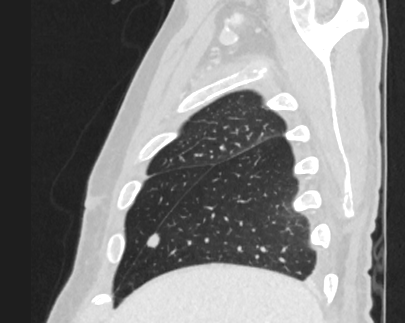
Thoracic CT, sagittal reformatted image, lung window settings.
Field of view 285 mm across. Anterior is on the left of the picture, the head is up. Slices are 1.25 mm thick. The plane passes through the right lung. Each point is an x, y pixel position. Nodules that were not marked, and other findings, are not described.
{"findings": "Oval solid pulmonary nodule in the right basal lung, about 10 x 7 mm.", "position": "(154, 241).", "impression": "10 mm solid pulmonary nodule in the basal zone of the right lung."}